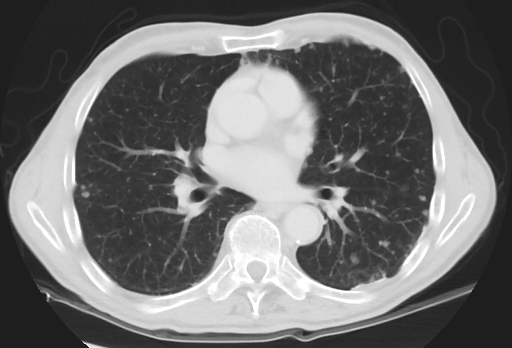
Chest CT with intravenous contrast, transverse slice, lung window settings.
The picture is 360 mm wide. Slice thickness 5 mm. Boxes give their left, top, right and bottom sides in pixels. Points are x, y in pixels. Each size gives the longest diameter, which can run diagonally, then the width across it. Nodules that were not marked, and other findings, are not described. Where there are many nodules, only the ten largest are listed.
This slice shows many nodules. (1) Nodule, 0.6 x 0.6 cm, in the right lung, close to the pleura, within left=81, top=192, right=89, bottom=199. (2) Nodule, 0.5 x 0.4 cm, in the mid zone of the left lung, anterior, at (297, 50). (3) 0.6 x 0.4 cm nodule in the mid zone of the left lung, anterior, abutting the pleura, within left=309, top=43, right=316, bottom=49. (4) 0.8 x 0.6 cm nodule in the left mid zone, anterior, against the costal pleura, within left=341, top=39, right=352, bottom=46. (5) 0.9 x 0.6 cm lesion in the mid zone of the left lung, posterior, within left=350, top=254, right=359, bottom=266. (6) Nodule, 0.7 x 0.4 cm, in the left mid zone, anterior, abutting the pleura, within left=366, top=46, right=376, bottom=51. (7) Nodule, 0.4 x 0.4 cm, in the left mid zone, surrounded by aerated lung, within left=370, top=201, right=376, bottom=206. (8) Nodule, 0.7 x 0.6 cm, in the left mid zone, posteriorly, within left=378, top=240, right=388, bottom=248. (9) 0.5 x 0.4 cm nodule in the left mid zone, away from the chest wall, at (398, 155). (10) 0.6 x 0.5 cm nodule in the left mid zone, in contact with the chest wall pleura, within left=422, top=210, right=428, bottom=217.